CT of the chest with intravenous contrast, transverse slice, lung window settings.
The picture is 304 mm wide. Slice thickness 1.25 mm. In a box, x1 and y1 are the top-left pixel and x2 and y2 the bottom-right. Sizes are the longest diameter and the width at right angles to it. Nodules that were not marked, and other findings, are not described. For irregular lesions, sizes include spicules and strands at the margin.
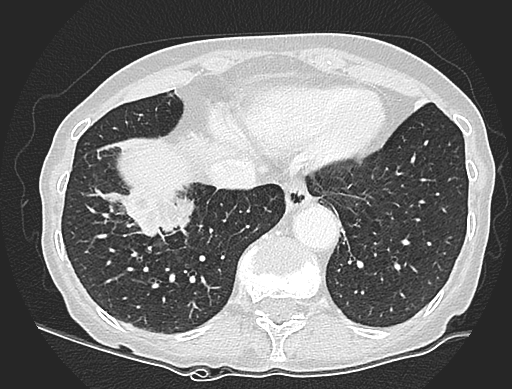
This slice shows a solid mass of about 52 by 28 mm in the lower zone of the right lung. It is larger on the slices above. Its bounding box is x1=107 y1=190 x2=192 y2=237.